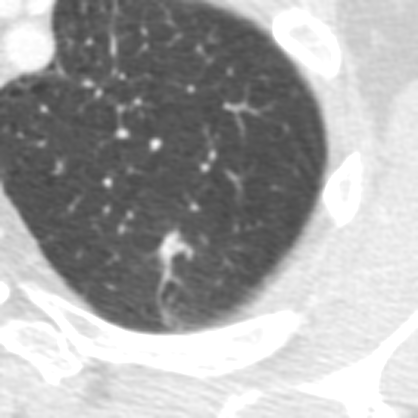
CT of the lungs, axial slice, magnified, lung window (level -600, width 1600 HU).
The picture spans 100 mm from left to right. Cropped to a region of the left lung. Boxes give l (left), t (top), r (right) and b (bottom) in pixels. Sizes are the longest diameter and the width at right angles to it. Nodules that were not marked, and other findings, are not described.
- Findings: Solid nodule in the left lung, about 11 by 9 mm. This slice passes near its lower edge.
- Position: It lies within l=159, t=230, r=196, b=273.